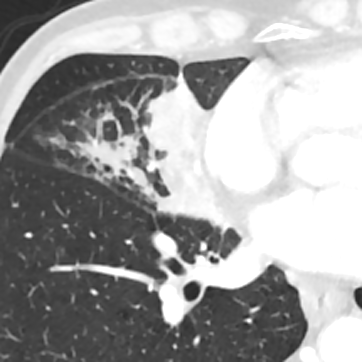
CT of the lungs, axial image, magnified, lung window (level -550, width 1400 HU).
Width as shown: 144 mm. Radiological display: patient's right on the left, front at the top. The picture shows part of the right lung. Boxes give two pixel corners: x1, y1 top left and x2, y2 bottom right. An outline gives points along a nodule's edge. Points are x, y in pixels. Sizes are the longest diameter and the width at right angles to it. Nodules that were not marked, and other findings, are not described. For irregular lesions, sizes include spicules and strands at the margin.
This slice shows at least two lesions. (1) Irregular mass or group of merging nodules, 3.2 x 1.6 cm, in the right lung, outline 89,149 102,164 111,164 116,173 125,169 147,194 154,195 144,176 120,161 135,152 135,140 123,138 125,146 116,150 102,145. (2) 6.0 x 2.9 cm group of merging nodules or irregular mass in the right lung, within x1=147 y1=78 x2=224 y2=223.